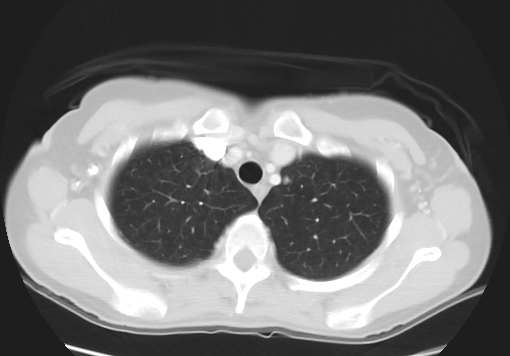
Chest CT with intravenous contrast, transverse slice, lung window settings.
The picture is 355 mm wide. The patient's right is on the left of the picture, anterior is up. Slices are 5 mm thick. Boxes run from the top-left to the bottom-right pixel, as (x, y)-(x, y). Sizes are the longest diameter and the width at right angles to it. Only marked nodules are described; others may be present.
FINDINGS: This slice shows a nodule of about 6 mm in the left upper lung, anteriorly. Its bounding box is (284, 176)-(290, 184).
Summary: Nodule in the left upper lung, mean diameter 5 mm.